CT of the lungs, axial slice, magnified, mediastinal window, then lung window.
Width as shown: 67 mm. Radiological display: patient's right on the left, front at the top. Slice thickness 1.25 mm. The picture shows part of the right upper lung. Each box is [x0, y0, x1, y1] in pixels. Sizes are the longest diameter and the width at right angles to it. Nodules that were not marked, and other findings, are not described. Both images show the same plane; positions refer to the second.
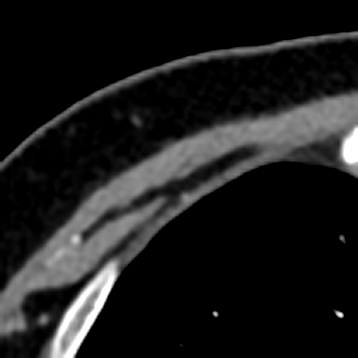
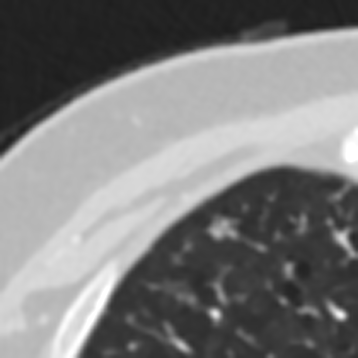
FINDINGS: A lung nodule is seen in the upper zone of the right lung, peripheral; it measures about 4 mm on this slice. It lies within [215, 222, 231, 241].
Summary: Lung nodule in the upper zone of the right lung, mean diameter 3 mm.